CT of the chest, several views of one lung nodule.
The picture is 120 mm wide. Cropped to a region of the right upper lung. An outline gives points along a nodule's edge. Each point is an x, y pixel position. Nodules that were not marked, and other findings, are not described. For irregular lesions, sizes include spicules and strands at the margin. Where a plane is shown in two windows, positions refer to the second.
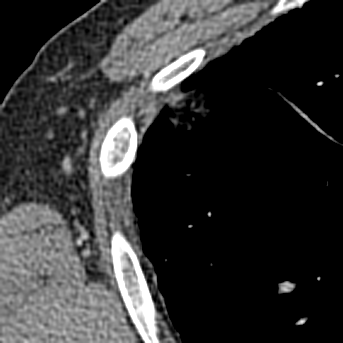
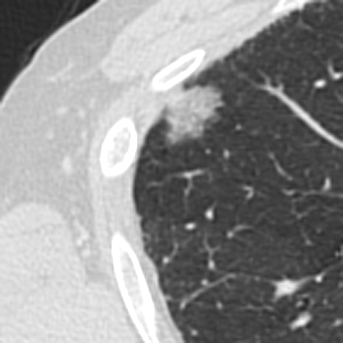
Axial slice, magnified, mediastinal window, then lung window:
This slice shows an irregularly shaped lung nodule of about 24 by 17 mm in the right upper zone, in contact with the chest wall pleura. Its outline runs through (220, 93) (197, 88) (174, 97) (169, 107) (175, 117) (168, 118) (174, 131) (168, 137) (176, 142) (189, 130) (198, 137) (206, 118) (220, 120) (216, 108) (225, 105).
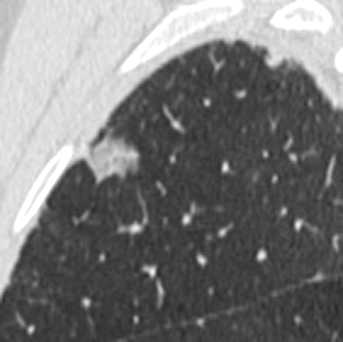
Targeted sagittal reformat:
About 18 by 16 mm here. Outline: (88, 156) (89, 164) (96, 171) (99, 181) (116, 170) (123, 175) (128, 170) (138, 168) (137, 160) (127, 157) (127, 149) (122, 140) (105, 140).
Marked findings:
Lung nodule in the upper zone of the right lung. It measures 24 by 17 mm on its widest slice and 15 mm from top to bottom, volume about 2.4 mL.